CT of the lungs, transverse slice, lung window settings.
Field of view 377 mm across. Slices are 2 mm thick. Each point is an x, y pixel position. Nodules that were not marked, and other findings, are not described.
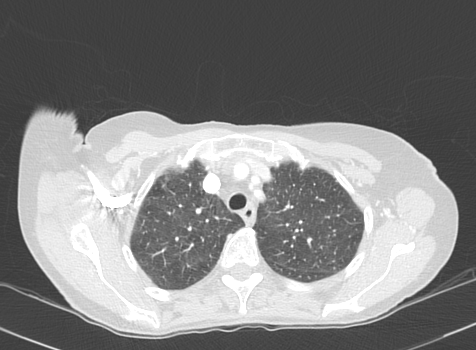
A lung nodule is seen in the left upper zone, posterior; it measures about 2 mm on this slice. Position: (334, 268).